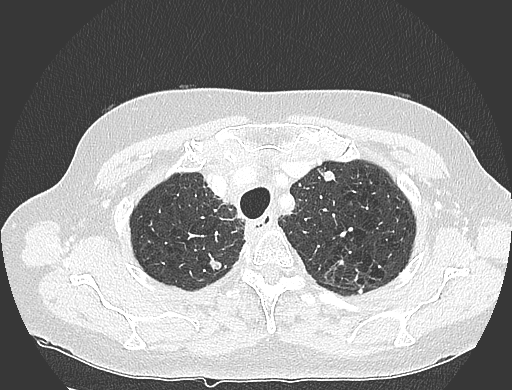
Thoracic CT with intravenous contrast, axial slice, lung window settings.
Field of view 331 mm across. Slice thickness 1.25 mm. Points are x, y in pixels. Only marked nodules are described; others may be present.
Findings: This slice shows five pulmonary nodules. (1) 0.8 x 0.7 cm nodule in the apical zone of the right lung, posteriorly, close to the pleura, at (215, 265). (2) Nodule, 0.3 x 0.2 cm, in the left upper lung, anterior, peripheral, at (300, 184). (3) Nodule, 0.8 x 0.7 cm, in the left upper lung, anteriorly, at (328, 176). (4) 0.5 x 0.4 cm nodule in the left upper lung, posteriorly, surrounded by aerated lung, at (341, 263). (5) 0.4 x 0.4 cm nodule in the upper zone of the left lung, posterior, abutting the pleura, at (361, 291).
Conclusion: Five pulmonary nodules in both lungs, the largest 0.8 cm on this slice.